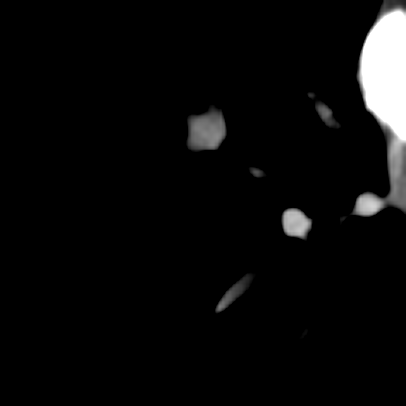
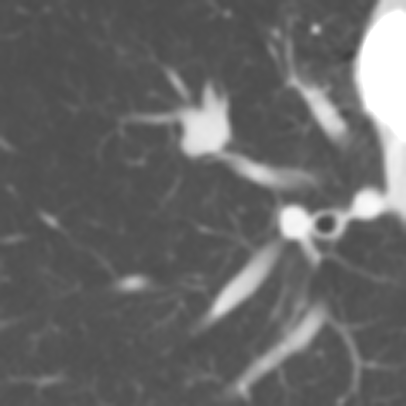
Chest CT, transverse slice, magnified, mediastinal window, then lung window.
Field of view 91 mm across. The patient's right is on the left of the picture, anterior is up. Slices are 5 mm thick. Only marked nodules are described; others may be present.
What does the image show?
There is a nodule in the lung, away from the chest wall, measuring about 18 by 13 mm.